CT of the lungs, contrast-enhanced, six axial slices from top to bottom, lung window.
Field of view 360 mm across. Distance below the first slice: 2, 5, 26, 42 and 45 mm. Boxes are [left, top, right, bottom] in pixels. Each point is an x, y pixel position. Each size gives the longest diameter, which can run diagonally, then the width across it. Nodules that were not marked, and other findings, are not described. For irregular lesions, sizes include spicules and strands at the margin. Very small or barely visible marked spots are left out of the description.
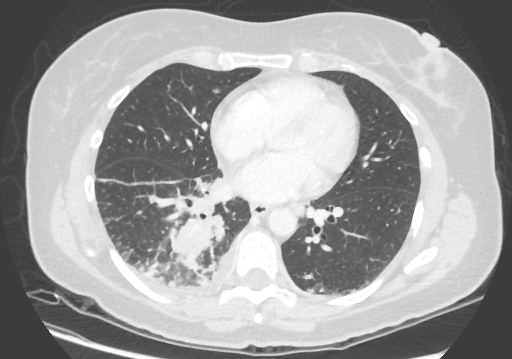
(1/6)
This slice shows at least five lesions. (1) Group of merging nodules or irregular mass, 76 x 58 mm, in the right lung, posteriorly, within [150, 177, 233, 283]. (2) Nodule, 5 mm, in the right lung, anteriorly, within [213, 89, 219, 93]. (3) Nodule, 7 x 5 mm, in the left lung, posterior, subpleural, within [304, 272, 313, 279]. (4) 6 x 4 mm nodule in the left lung, posteriorly, within [307, 287, 316, 292]. (5) Nodule, 5 x 3 mm, in the left lung, posterior, within [318, 288, 325, 292].
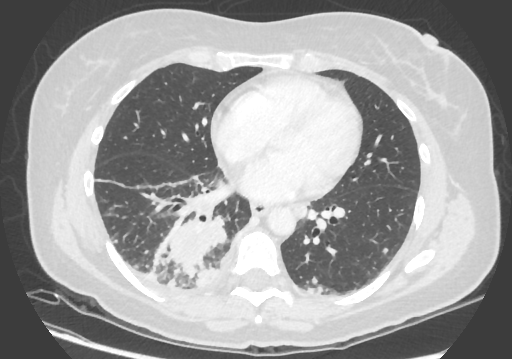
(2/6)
At least seven lesions are seen on this slice. (1) Nodule, 4 x 2 mm, in the right lung, posterior, at (115, 241). (2) Nodule, 3 mm, in the right lung, posterior, at (146, 252). (3) Irregular mass or group of merging nodules, 88 x 52 mm, in the right lung, posteriorly, within [147, 182, 233, 287]. (4) Nodule, 3 mm, in the left lung, posterior, close to the pleura, at (307, 282). (5) 7 x 5 mm nodule in the left lung, posterior, subpleural, within [312, 276, 318, 285]. (6) 14 x 6 mm irregular nodule or cluster of touching nodules in the left lung, posteriorly, abutting the pleura, within [308, 286, 328, 294]. (7) 5 mm nodule in the left lung, posteriorly, subpleural, within [382, 248, 389, 255].
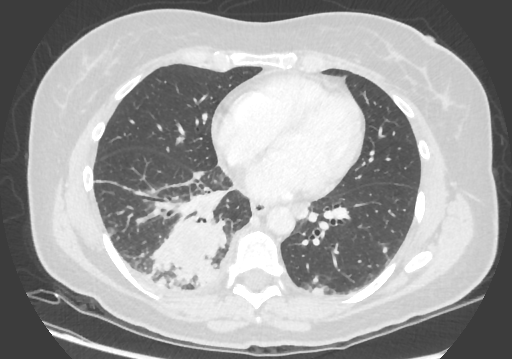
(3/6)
This slice shows at least ten lesions. (1) Nodule, 9 x 4 mm, in the right lung, surrounded by aerated lung, within [137, 191, 149, 196]. (2) Nodule, 4 x 2 mm, in the right lung, posterior, at (142, 255). (3) 3 mm nodule in the right lung, away from the chest wall, at (153, 190). (4) 6 mm nodule in the right lung, surrounded by aerated lung, within [176, 138, 183, 144]. (5) Group of merging nodules or irregular mass, 84 x 67 mm, in the right lung, posteriorly, within [149, 187, 230, 288]. (6) Nodule, 10 x 7 mm, in the right lung, away from the chest wall, within [193, 170, 204, 179]. (7) Nodule, 6 x 4 mm, in the right lung, anteriorly, at (205, 117). (8) 5 mm nodule in the left lung, posterior, at (316, 279). (9) Nodule, 10 x 7 mm, in the left lung, posterior, in contact with the chest wall pleura, within [312, 287, 325, 295]. (10) Nodule, 5 mm, in the left lung, posterior, peripheral, at (385, 251).
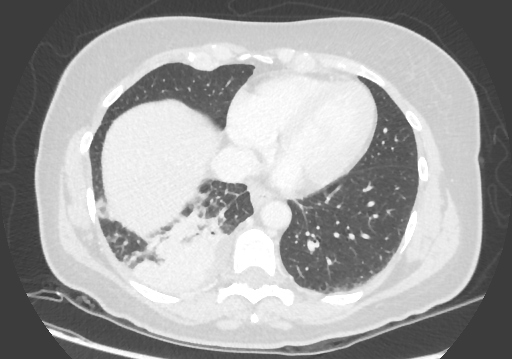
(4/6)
This slice shows at least two lesions. (1) 12 x 8 mm irregular nodule or cluster of touching nodules in the right lung, posteriorly, within [96, 200, 105, 216]. (2) Solid mass, 70 x 50 mm, in the right lung, posteriorly, within [132, 209, 225, 293].
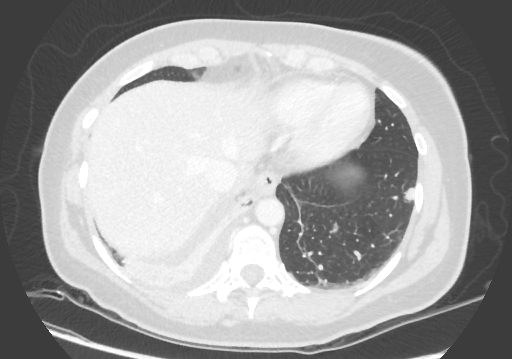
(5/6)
This slice shows two pulmonary nodules. (1) Nodule, 8 x 5 mm, in the left lung, within [331, 222, 338, 232]. (2) 10 x 8 mm solid nodule in the left lung, within [404, 188, 414, 200].
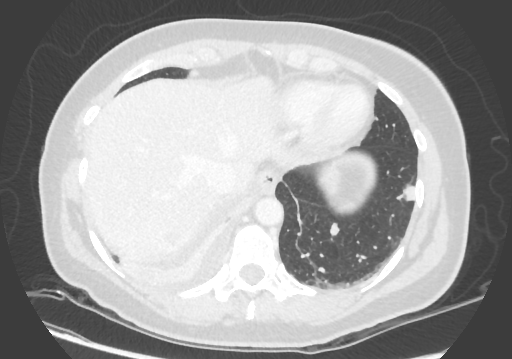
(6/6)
There are three pulmonary nodules on this slice. (1) Nodule, 5 x 3 mm, in the left lung, posteriorly, subpleural, within [319, 267, 325, 272]. (2) Nodule, 9 x 6 mm, in the left lung, within [331, 223, 339, 235]. (3) Solid nodule, 15 x 12 mm, in the left lung, against the costal pleura, within [397, 184, 416, 201].
Conclusion: Multiple pulmonary lesions in both lungs.